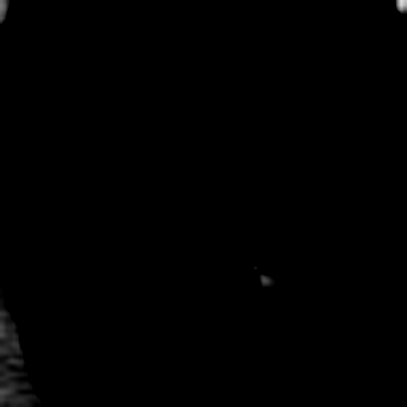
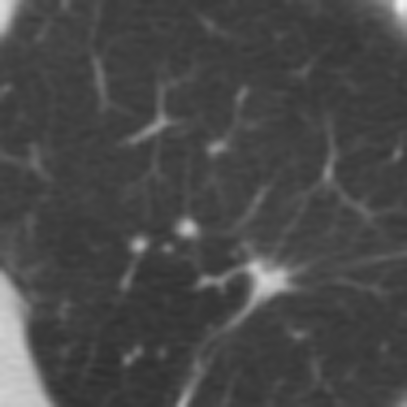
CT of the lungs, magnified transverse slice, mediastinal window, then lung window.
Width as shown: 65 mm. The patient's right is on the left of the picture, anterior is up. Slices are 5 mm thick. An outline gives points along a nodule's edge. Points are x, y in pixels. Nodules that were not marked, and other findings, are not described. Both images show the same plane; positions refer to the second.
FINDINGS: There is a pulmonary nodule in the lung, away from the chest wall, measuring about 0.9 x 0.7 cm. Its outline runs through 293,274 265,260 248,265 255,279 252,309 288,289.
IMPRESSION: 0.9 cm pulmonary nodule in the lung.